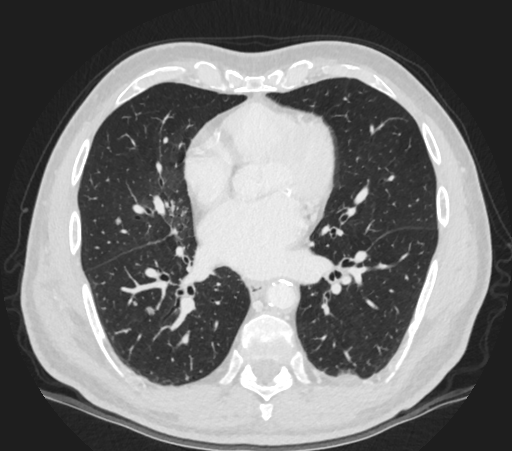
CT of the lungs with intravenous contrast, transverse slice, lung window.
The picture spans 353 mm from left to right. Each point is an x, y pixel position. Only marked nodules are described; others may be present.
This slice shows three pulmonary nodules. (1) Nodule, 0.5 x 0.4 cm, in the right lung, away from the chest wall, at (118, 221). (2) 0.4 x 0.3 cm nodule in the right lung, posterior, away from the chest wall, at (135, 303). (3) 0.5 x 0.4 cm solid nodule in the right lung, posterior, at (150, 311).